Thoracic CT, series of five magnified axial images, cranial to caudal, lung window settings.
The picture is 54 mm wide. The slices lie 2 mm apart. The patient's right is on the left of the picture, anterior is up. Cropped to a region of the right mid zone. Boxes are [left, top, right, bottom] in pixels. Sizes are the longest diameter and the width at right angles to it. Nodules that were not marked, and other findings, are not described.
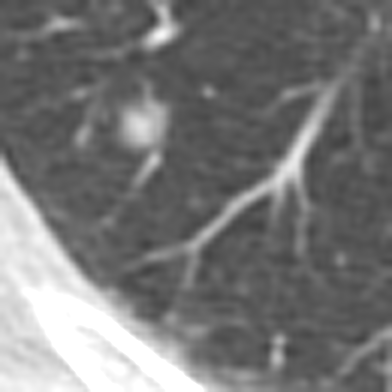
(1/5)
This slice shows a solid lung nodule of about 6 mm in the mid zone of the right lung. This slice passes near its upper edge. Position: [121, 109, 156, 150].
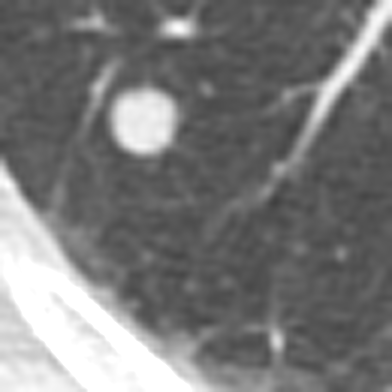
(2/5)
This slice shows a solid lung nodule of about 9 mm in the right mid zone. Location on the image: [121, 96, 174, 156].
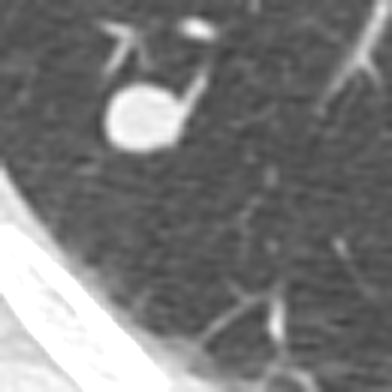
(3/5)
Ovoid solid lung nodule in the right mid lung, about 12 x 9 mm. It is dense throughout, with no ground-glass part. Position: [109, 90, 192, 150].
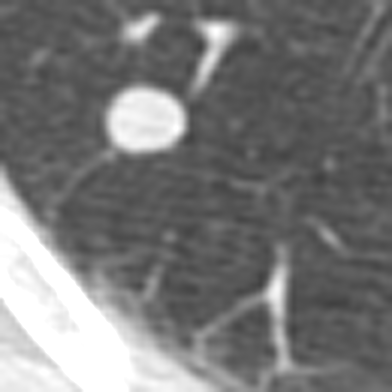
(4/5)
This slice shows a round solid lung nodule of about 10 x 9 mm in the mid zone of the right lung. Its bounding box is [115, 90, 186, 156].
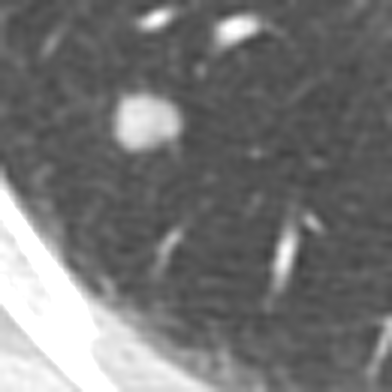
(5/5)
A solid lung nodule is seen in the mid zone of the right lung; it measures about 10 x 8 mm on this slice. Its bounding box is [115, 96, 186, 156].
Impression: Solid lung nodule in the mid zone of the right lung. It is 12 x 9 mm at its widest and spans 11 mm craniocaudally.